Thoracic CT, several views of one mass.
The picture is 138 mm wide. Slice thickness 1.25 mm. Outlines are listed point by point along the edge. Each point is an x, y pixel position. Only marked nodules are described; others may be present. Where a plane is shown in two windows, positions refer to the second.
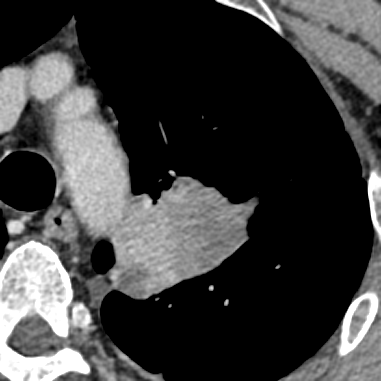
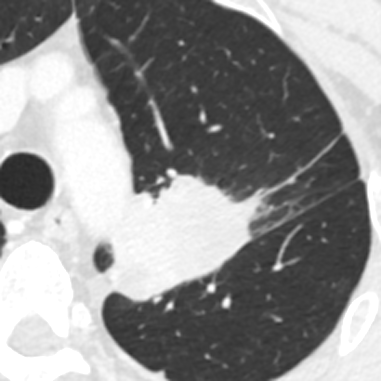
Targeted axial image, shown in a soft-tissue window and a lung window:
Solid mass in the lung, against the mediastinum or hilum, about 65 x 40 mm. It is of uniform soft-tissue density and hides the vessels within it. It is of soft-tissue attenuation, about 80 HU. Outline: 263,192 234,204 214,186 178,177 155,204 148,192 135,194 112,236 115,261 108,272 112,289 127,298 147,300 218,270 250,242 248,224.
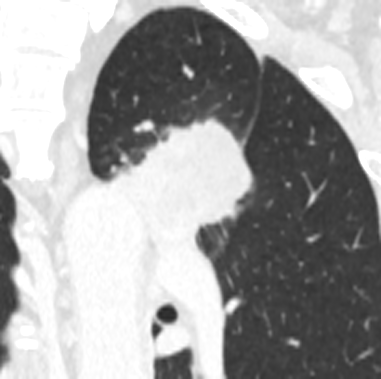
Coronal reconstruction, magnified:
This plane shows a solid mass of about 51 x 45 mm in the lung. Outline: 214,121 194,124 189,131 172,131 131,175 112,180 111,188 119,189 143,215 156,244 194,247 199,226 233,213 235,201 252,180 244,150.
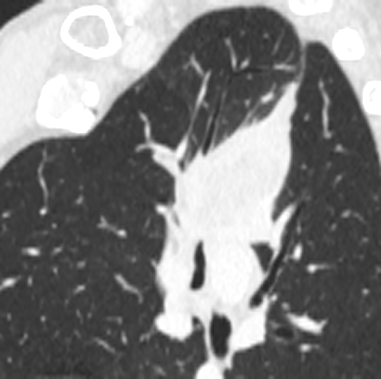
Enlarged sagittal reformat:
A solid mass is seen in the lung; it measures about 72 x 42 mm on this plane. Its outline runs through 292,86 270,117 237,131 183,176 176,170 179,226 174,241 180,250 212,251 217,244 270,239 273,198 286,182.
Conclusion: Solid mass in the lung. It has a volume of about 45 mL and a craniocaudal extent of 60 mm.